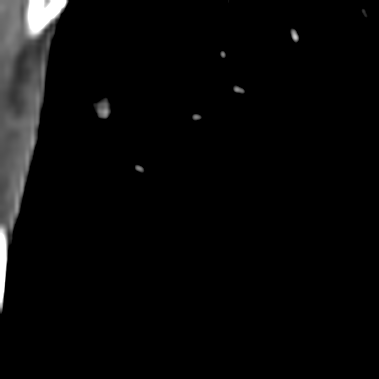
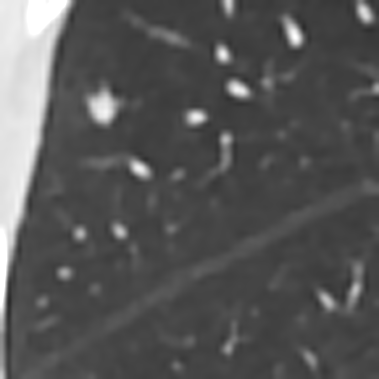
CT of the chest, magnified transverse slice, mediastinal window, then lung window.
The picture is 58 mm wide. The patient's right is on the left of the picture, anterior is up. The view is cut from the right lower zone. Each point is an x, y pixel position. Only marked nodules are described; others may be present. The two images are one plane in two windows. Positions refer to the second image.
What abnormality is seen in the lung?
There is a nodule in the right lower lung, peripheral, measuring about 5 mm.
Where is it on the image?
Position: (102, 110).